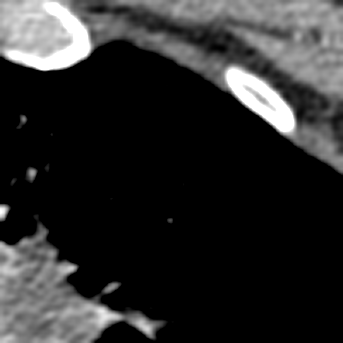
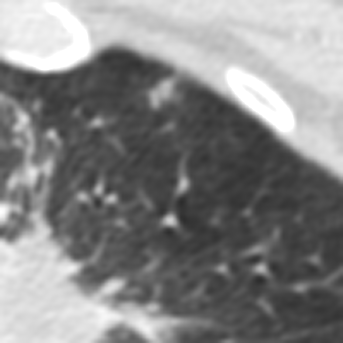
CT of the chest, targeted axial slice, mediastinal window, then lung window.
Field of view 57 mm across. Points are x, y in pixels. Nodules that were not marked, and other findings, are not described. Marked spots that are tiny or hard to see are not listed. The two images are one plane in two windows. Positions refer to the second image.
On this image: There is a nodule in the lung, close to the pleura, measuring about 0.4 x 0.3 cm. It lies about 3 mm from the chest wall pleura. Position: (162, 94).
Summary: Nodule in the lung, 0.4 cm.